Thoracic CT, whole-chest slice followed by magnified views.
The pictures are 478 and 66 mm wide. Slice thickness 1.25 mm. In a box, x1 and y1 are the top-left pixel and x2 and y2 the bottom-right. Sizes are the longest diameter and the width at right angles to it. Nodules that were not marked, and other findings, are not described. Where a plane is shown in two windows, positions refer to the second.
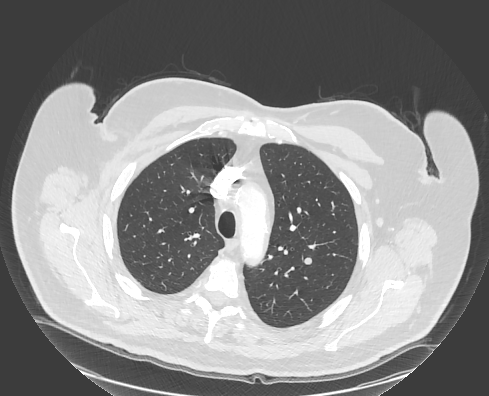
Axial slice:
There is a solid nodule in the left upper lung, surrounded by aerated lung, measuring about 8 mm. Its bounding box is x1=305 y1=258 x2=312 y2=264.
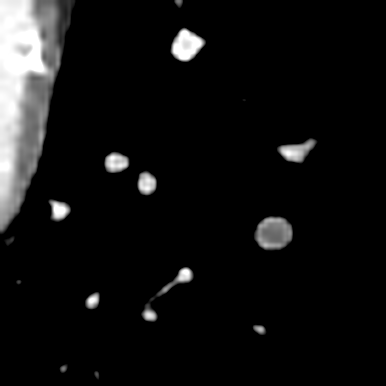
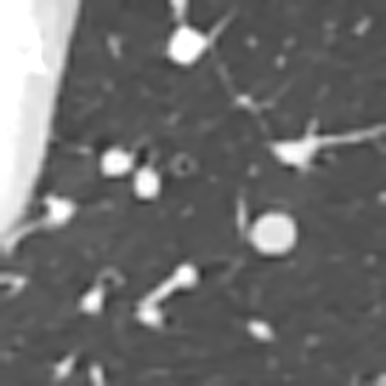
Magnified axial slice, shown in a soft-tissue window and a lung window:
A solid nodule is seen in the upper zone of the left lung, surrounded by aerated lung; it measures about 8 mm on this slice. Location on the image: x1=255 y1=216 x2=300 y2=254.
Impression: Solid nodule in the left upper lung, up to 8 mm on these images.